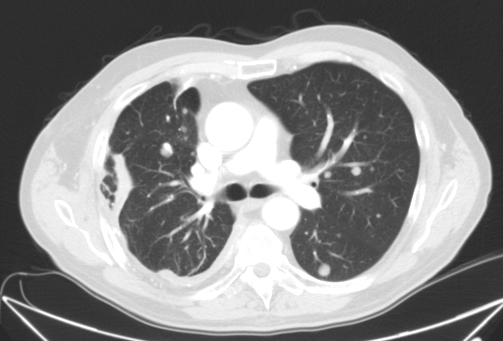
CT of the lungs, axial slice, lung window.
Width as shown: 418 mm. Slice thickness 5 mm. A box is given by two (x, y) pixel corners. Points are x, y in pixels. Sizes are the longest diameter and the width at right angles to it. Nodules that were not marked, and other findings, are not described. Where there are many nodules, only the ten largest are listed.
- Findings: This slice shows 12 pulmonary nodules. (1) 8 by 6 mm nodule in the right lung, within (161, 148)-(168, 156). (2) 6 by 4 mm nodule in the right lung, anterior, at (183, 127). (3) Nodule, 6 mm, in the right lung, anteriorly, at (184, 110). (4) Nodule, 11 by 11 mm, in the left lung, posterior, peripheral, within (319, 264)-(331, 276). (5) 7 by 5 mm nodule in the left lung, within (324, 172)-(331, 178). (6) 4 mm nodule in the left lung, posteriorly, at (338, 235). (7) 8 mm nodule in the left lung, away from the chest wall, within (352, 167)-(361, 175). (8) 4 mm nodule in the left lung, away from the chest wall, at (365, 137). (9) Nodule, 4 mm, in the left lung, surrounded by aerated lung, at (372, 168). (10) 5 mm nodule in the left lung, away from the chest wall, at (378, 214).
- Impression: 12 pulmonary nodules in both lungs, the largest 11 mm on this slice.